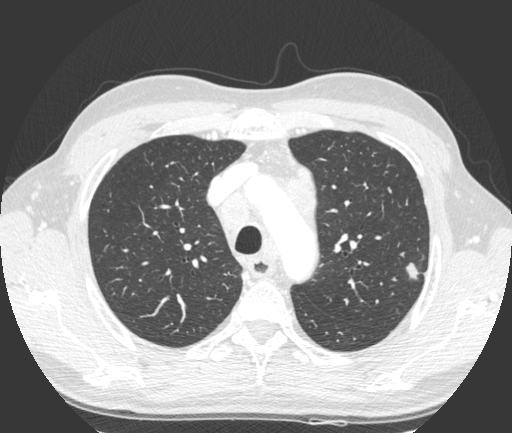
CT of the lungs, axial slice, lung window.
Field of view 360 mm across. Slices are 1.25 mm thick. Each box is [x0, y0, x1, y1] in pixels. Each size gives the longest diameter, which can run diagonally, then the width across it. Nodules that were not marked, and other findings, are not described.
FINDINGS: A solid nodule is seen in the left upper lung; it measures about 13 x 8 mm on this slice. It lies within [406, 263, 419, 279].